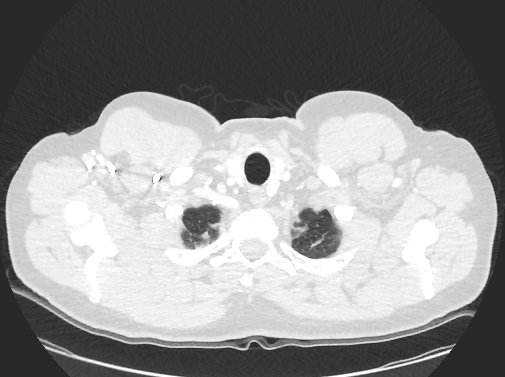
Thoracic CT with intravenous contrast, an overview slice, then enlarged views.
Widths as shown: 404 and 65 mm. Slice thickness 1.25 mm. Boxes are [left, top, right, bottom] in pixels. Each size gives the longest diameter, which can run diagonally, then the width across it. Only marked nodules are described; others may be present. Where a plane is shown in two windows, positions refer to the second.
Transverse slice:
There is a nodule in the right upper lobe, measuring about 7 mm. Its bounding box is [202, 231, 209, 239].
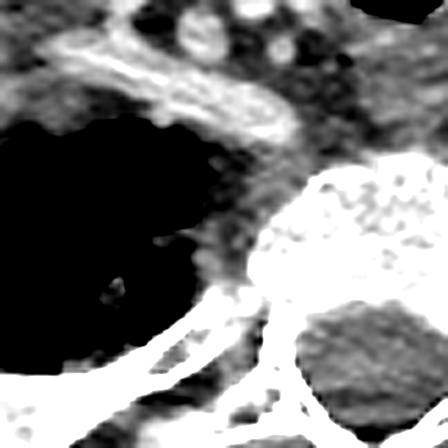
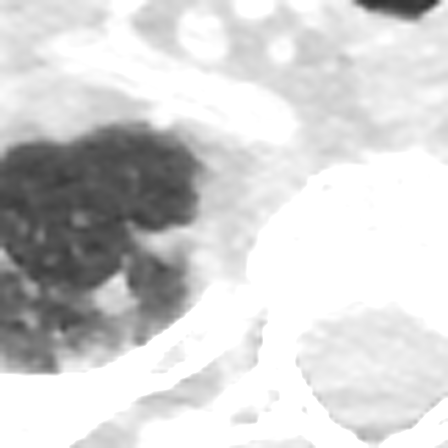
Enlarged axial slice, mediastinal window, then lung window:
A nodule is seen in the right upper lobe; it measures about 7 mm on this slice. It lies within [96, 273, 137, 320].
Summary: Nodule in the right upper lobe, up to 7 mm on these images.